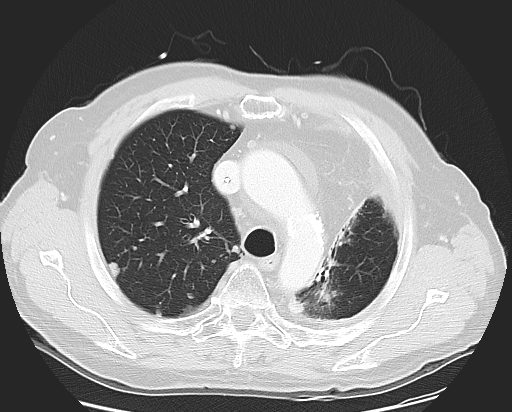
Chest CT, contrast-enhanced, six axial slices from top to bottom, lung window.
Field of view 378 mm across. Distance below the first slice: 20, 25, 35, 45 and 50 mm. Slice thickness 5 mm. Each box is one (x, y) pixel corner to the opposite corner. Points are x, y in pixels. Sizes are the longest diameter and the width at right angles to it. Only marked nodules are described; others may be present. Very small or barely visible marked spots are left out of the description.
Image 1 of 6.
There are seven pulmonary nodules on this slice. (1) 12 x 7 mm lung nodule in the right upper zone, posteriorly, within (109, 262) to (118, 278). (2) Lung nodule, 7 x 5 mm, in the upper zone of the right lung, posteriorly, within (156, 309) to (162, 317). (3) Lung nodule, 5 mm, in the upper zone of the right lung, posteriorly, surrounded by aerated lung, within (187, 294) to (193, 297). (4) Lung nodule, 3 mm, in the right upper lung, posterior, at (213, 261). (5) Lung nodule, 4 mm, anterior, in contact with the chest wall pleura, at (232, 126). (6) Lung nodule, 8 x 6 mm, in the left lung, posteriorly, within (323, 294) to (332, 303). (7) 6 x 4 mm lung nodule in the left lung, posteriorly, away from the chest wall, at (334, 292).
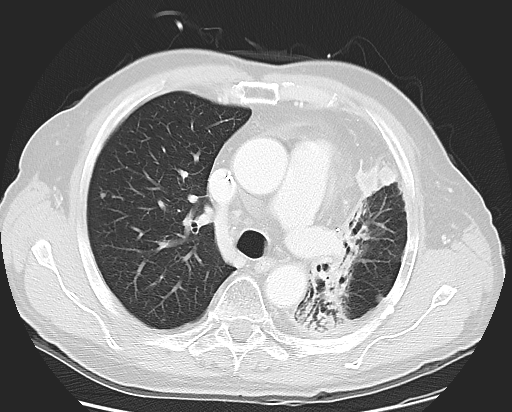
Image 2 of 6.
This slice shows at least three nodules. (1) Lung nodule, 3 mm, in the upper zone of the right lung, posterior, subpleural, at (163, 320). (2) 6 x 4 mm lung nodule in the left lung, at (380, 252). (3) 5 x 3 mm lung nodule in the left lung, within (382, 227) to (388, 230).
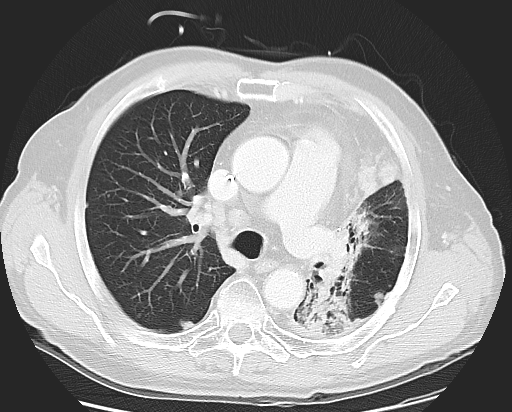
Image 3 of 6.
This slice shows two pulmonary nodules. (1) 5 mm lung nodule in the right upper lung, at (103, 194). (2) Lung nodule, 6 mm, in the left lung, posteriorly, in contact with the chest wall pleura, within (376, 294) to (382, 301).
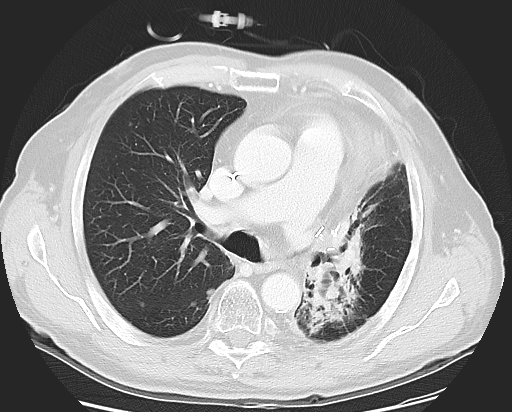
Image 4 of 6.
This slice shows at least three nodules. (1) Lung nodule, 6 mm, in the right lung, posterior, within (138, 301) to (144, 307). (2) Lung nodule, 6 x 4 mm, in the right lung, posteriorly, within (190, 302) to (197, 307). (3) 6 mm lung nodule in the right lung, at (198, 168).
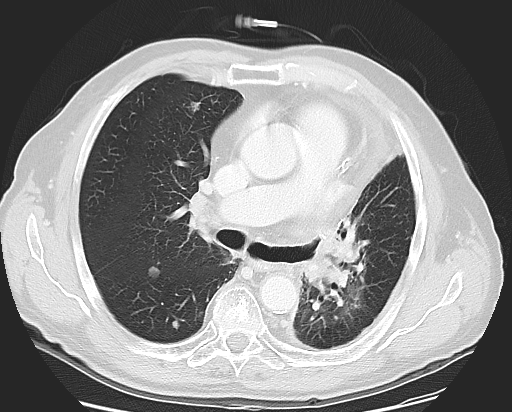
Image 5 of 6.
A lung nodule is seen in the right lung, posteriorly, away from the chest wall; it measures about 9 mm on this slice. Position: (148, 269) to (159, 279).
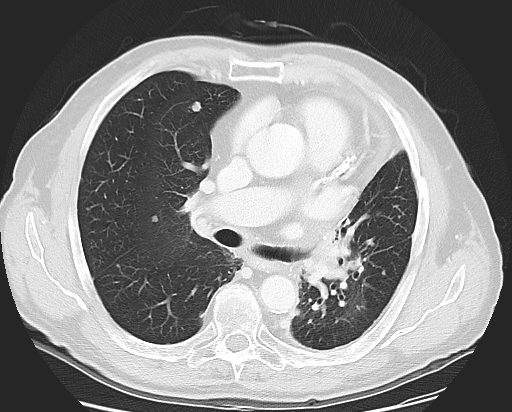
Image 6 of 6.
There are three pulmonary nodules on this slice. (1) Lung nodule, 8 x 6 mm, in the mid zone of the right lung, posterior, peripheral, within (172, 320) to (179, 330). (2) 10 x 9 mm lung nodule in the right mid zone, anteriorly, within (190, 101) to (201, 111). (3) Lung nodule, 6 x 3 mm, in the left lung, posterior, away from the chest wall, at (336, 319).
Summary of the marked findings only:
Multiple pulmonary nodules in both lungs.